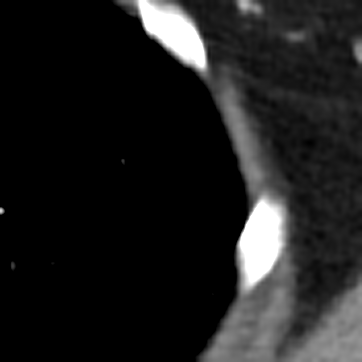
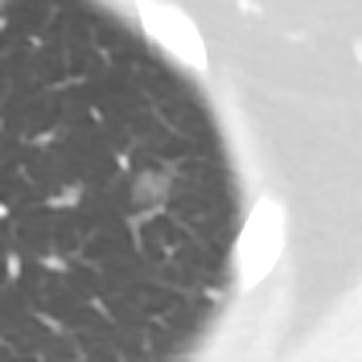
Chest CT, targeted transverse slice, mediastinal window, then lung window.
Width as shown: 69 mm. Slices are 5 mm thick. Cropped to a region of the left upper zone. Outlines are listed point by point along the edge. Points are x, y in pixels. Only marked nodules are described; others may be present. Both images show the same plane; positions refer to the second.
Findings: There is a lung nodule in the upper zone of the left lung, subpleural, measuring about 12 x 9 mm. Distance to the pleura is about 9 mm. Its edge follows 179,165 173,162 160,173 154,169 138,173 128,191 129,205 166,208 180,178.
Conclusion: 12 mm lung nodule in the left upper zone.